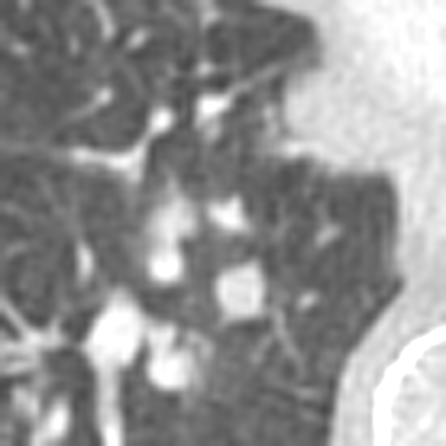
Chest CT, magnified axial image, lung window settings.
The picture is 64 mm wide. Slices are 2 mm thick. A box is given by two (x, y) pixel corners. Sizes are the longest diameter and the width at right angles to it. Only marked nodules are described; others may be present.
On this image: Solid nodule in the lung, away from the chest wall, about 9 mm. Position: (220, 261)-(270, 322).